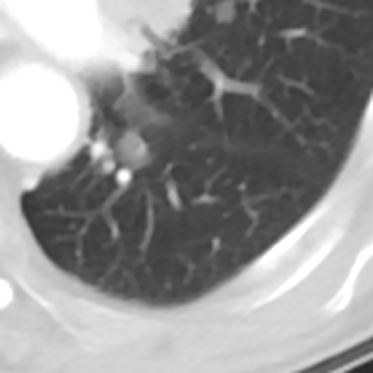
CT of the lungs, series of three enlarged axial images, cranial to caudal, lung window (level -450, width 1500 HU).
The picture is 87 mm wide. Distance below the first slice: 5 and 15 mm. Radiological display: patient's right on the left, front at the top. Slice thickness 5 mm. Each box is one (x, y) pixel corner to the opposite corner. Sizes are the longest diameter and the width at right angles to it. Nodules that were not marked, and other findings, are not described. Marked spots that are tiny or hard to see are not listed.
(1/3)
This slice shows at least two nodules. (1) 1.0 x 0.7 cm solid nodule, within (115, 129) to (149, 168). (2) 0.6 x 0.5 cm nodule, within (212, 3) to (235, 23).
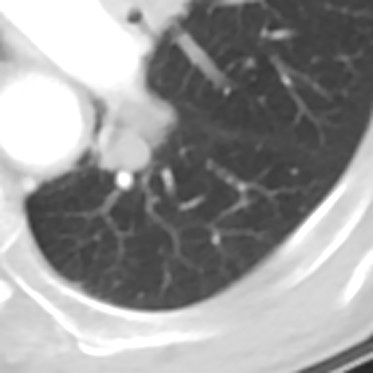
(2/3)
This slice shows a solid nodule of about 1.2 x 1.1 cm in the lung. Its bounding box is (102, 129) to (147, 171).
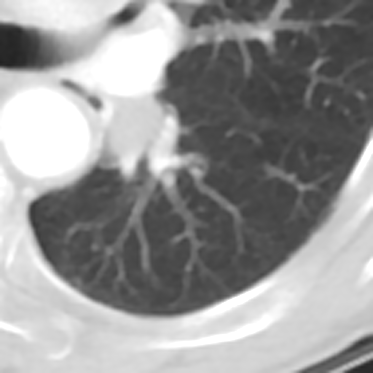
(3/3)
This slice shows a solid nodule of about 1.9 x 1.3 cm in the lung. It lies within (105, 97) to (165, 165).
Summary: These slices show multiple nodules.